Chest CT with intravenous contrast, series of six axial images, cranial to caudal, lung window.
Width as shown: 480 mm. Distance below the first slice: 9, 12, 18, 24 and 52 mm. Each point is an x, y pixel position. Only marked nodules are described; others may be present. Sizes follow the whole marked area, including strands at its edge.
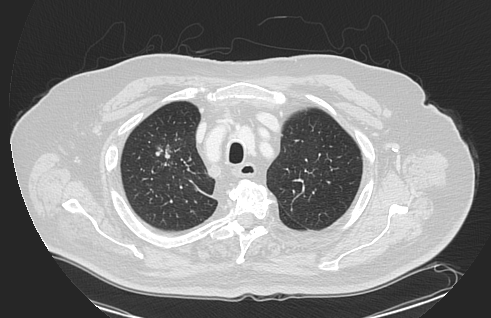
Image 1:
There are two pulmonary nodules on this slice. (1) 0.5 x 0.5 cm solid lesion in the right upper lobe, at (158, 154). (2) 0.5 x 0.4 cm solid lesion in the right upper lobe, at (167, 156).
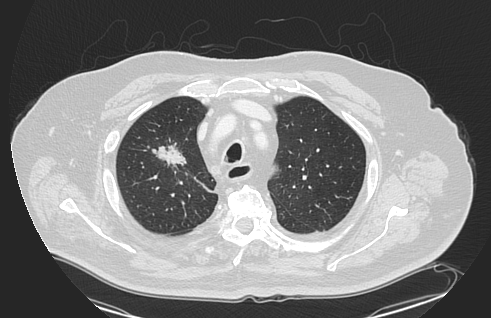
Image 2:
This slice shows a solid lung mass of about 3.0 x 1.6 cm in the right upper lobe. Location on the image: (173, 155).
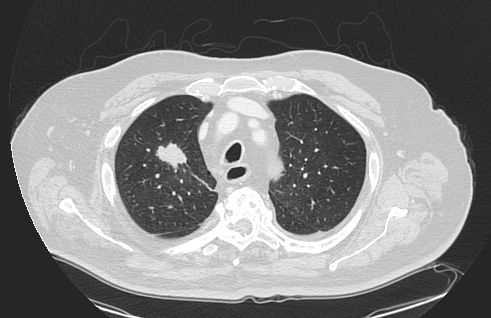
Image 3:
This slice shows a solid lung mass of about 3.0 x 2.0 cm in the right upper lobe, surrounded by aerated lung. It is of uniform soft-tissue density and hides the vessels within it. Position: (172, 154).
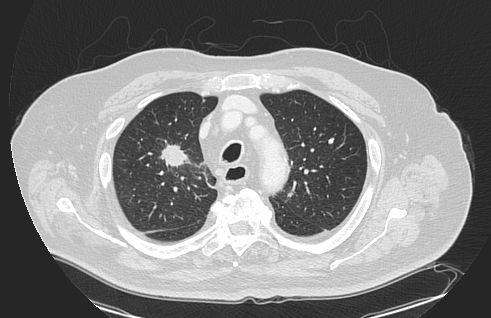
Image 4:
There is a solid lung mass in the right upper lobe, surrounded by aerated lung, measuring about 2.5 x 2.1 cm. It lies at (174, 156).
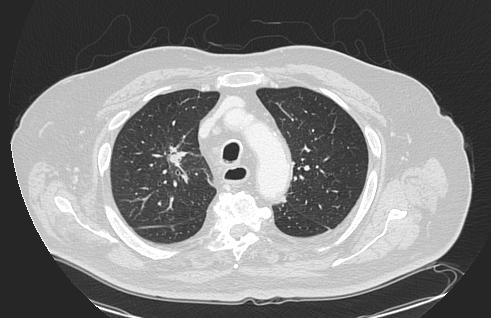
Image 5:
Solid lung mass in the right upper lobe, about 1.9 x 1.9 cm. Position: (175, 159).
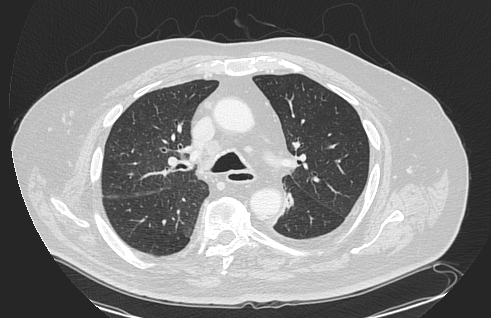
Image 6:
No nodule is marked on this slice.
Conclusion: Two nodules are seen on these slices in the right lung.